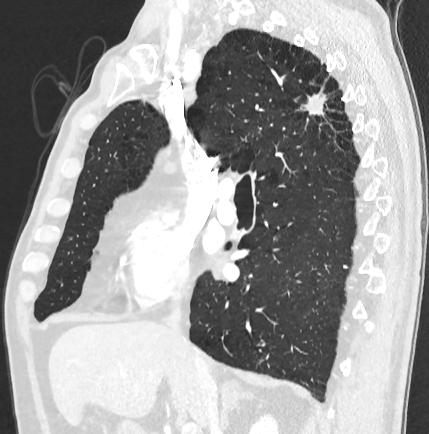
CT of the chest with intravenous contrast, sagittal reconstruction, lung window settings.
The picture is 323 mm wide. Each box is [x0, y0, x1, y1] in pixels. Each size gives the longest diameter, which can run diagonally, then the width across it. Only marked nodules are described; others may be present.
This plane shows a solid nodule of about 2.2 x 1.6 cm in the upper zone, posteriorly. Location on the image: [301, 94, 327, 113].